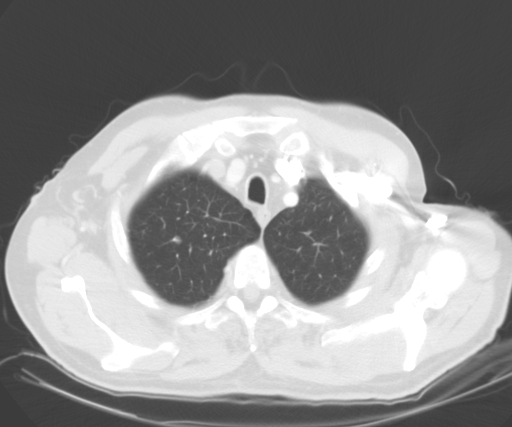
CT of the lungs with intravenous contrast, series of six axial images, cranial to caudal, lung window (level -600, width 1600 HU).
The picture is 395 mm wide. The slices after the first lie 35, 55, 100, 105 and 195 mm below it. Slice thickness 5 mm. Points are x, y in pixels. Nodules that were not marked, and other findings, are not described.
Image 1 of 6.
There is a nodule in the right upper lobe, measuring about 8 x 6 mm. Location on the image: (176, 239).
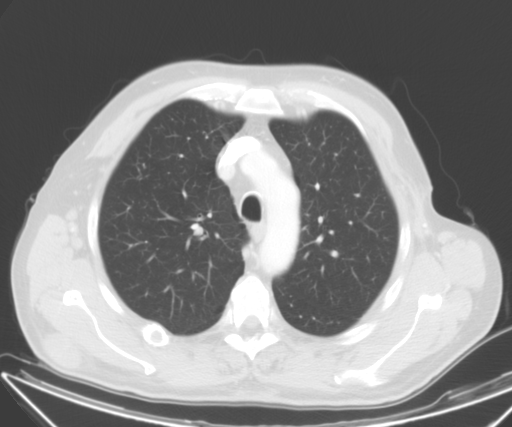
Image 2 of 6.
There is an ovoid nodule in the right upper zone, surrounded by aerated lung, measuring about 8 x 6 mm. Position: (199, 232).
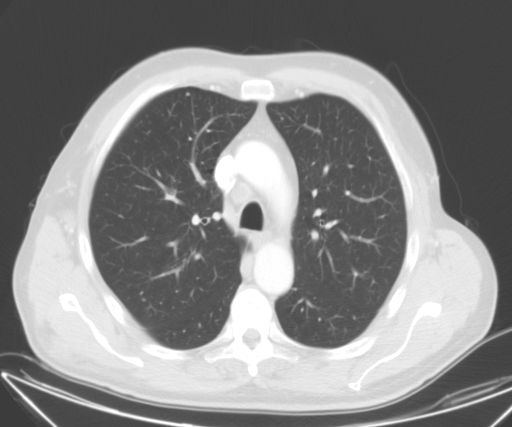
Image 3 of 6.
A nodule is seen in the upper zone of the right lung, anteriorly, peripheral; it measures about 4 mm on this slice. Location on the image: (188, 94).
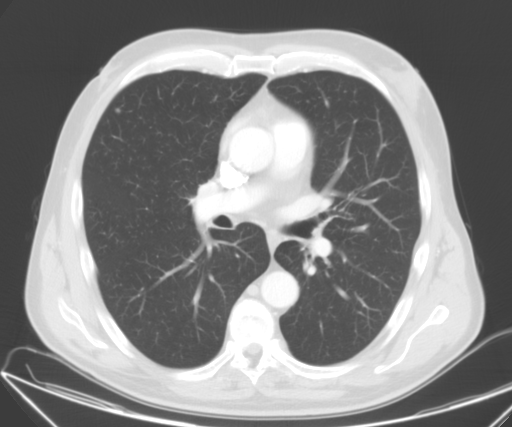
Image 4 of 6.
This slice shows a nodule of about 5 mm in the mid zone of the right lung, anterior, close to the pleura. It lies about 6 mm from the chest wall pleura. It lies at (117, 110).
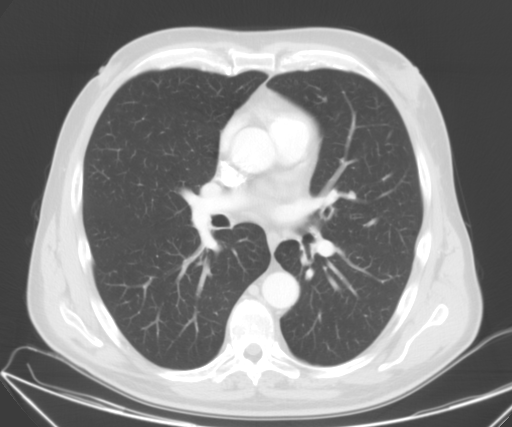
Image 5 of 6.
There is a rounded nodule in the mid zone of the left lung, away from the chest wall, measuring about 7 mm. Location on the image: (352, 194).
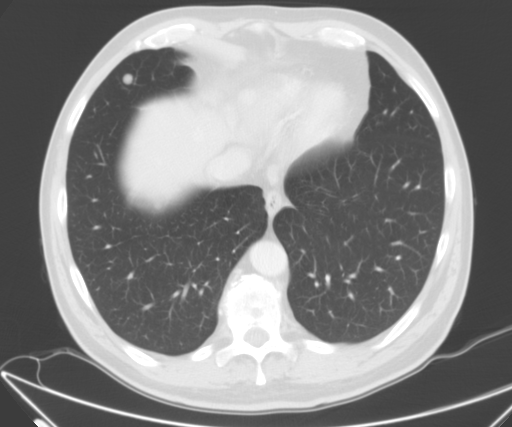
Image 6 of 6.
A rounded nodule is seen in the lower zone of the right lung, anterior, peripheral; it measures about 9 mm on this slice. Location on the image: (127, 79).
Summary: Multiple pulmonary nodules in both lungs.